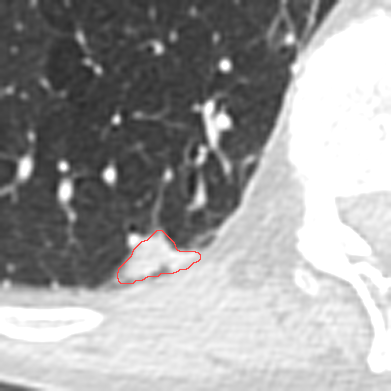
Thoracic CT, axial image, magnified, lung window settings.
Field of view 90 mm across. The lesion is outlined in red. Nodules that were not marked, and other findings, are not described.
Findings: This slice shows a solid nodule of about 19 x 10 mm in the lung.